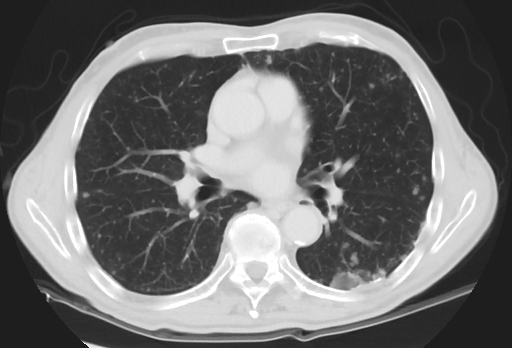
Chest CT, an overview slice, then enlarged views.
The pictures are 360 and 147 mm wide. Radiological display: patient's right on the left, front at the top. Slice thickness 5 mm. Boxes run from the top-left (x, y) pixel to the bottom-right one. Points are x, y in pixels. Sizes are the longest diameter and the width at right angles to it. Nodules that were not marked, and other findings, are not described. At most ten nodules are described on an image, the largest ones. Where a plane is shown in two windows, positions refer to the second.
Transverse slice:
This slice shows many lesions. (1) Nodule, 0.6 x 0.5 cm, in the right lung, subpleural, within (82, 192) to (90, 198). (2) 0.7 x 0.4 cm nodule, anteriorly, peripheral, at (269, 60). (3) Nodule, 0.6 x 0.4 cm, in the left mid lung, posterior, away from the chest wall, within (342, 244) to (348, 250). (4) Lesion, 1.2 x 0.7 cm, in the left mid zone, posteriorly, against the costal pleura, within (350, 252) to (358, 268). (5) Lesion, 3.9 x 1.6 cm, in the left mid zone, posterior, against the costal pleura, within (332, 268) to (386, 289). (6) 0.5 x 0.4 cm nodule in the left mid lung, anteriorly, surrounded by aerated lung, at (372, 85). (7) Nodule, 0.7 x 0.4 cm, in the left mid lung, posterior, against the costal pleura, within (399, 254) to (407, 262). (8) Nodule, 0.7 x 0.4 cm, in the left mid zone, close to the pleura, within (412, 113) to (418, 121). (9) 0.8 x 0.5 cm nodule in the left mid lung, subpleural, within (413, 185) to (420, 195). (10) 0.5 x 0.4 cm nodule in the left mid lung, peripheral, within (418, 196) to (425, 201).
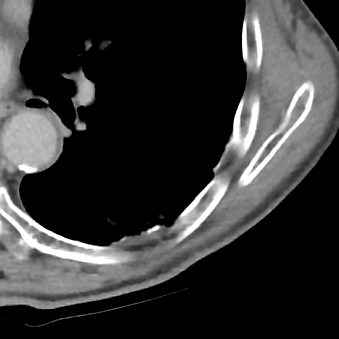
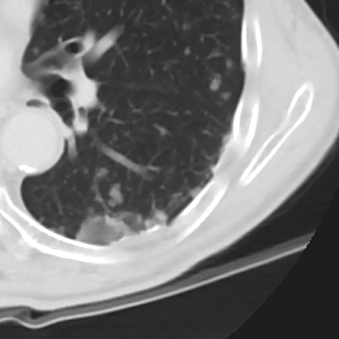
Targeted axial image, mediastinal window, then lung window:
There are eight pulmonary lesions on this slice. (1) Nodule, 0.6 x 0.4 cm, in the left lung, away from the chest wall, within (96, 170) to (106, 180). (2) 1.2 x 0.7 cm lesion in the mid zone of the left lung, abutting the pleura, within (109, 183) to (122, 209). (3) 3.9 x 1.6 cm lesion in the left mid zone, against the costal pleura, within (79, 209) to (168, 244). (4) 0.7 x 0.4 cm nodule in the left lung, in contact with the chest wall pleura, within (188, 187) to (201, 199). (5) 0.6 x 0.3 cm nodule in the left lung, against the costal pleura, within (211, 163) to (218, 175). (6) 0.8 x 0.5 cm nodule in the left lung, subpleural, within (211, 75) to (222, 91). (7) Nodule, 0.5 x 0.4 cm, in the left lung, peripheral, within (219, 92) to (231, 101). (8) 0.6 x 0.3 cm nodule in the left lung, peripheral, within (227, 59) to (233, 71).
Conclusion: Multiple pulmonary lesions in both lungs.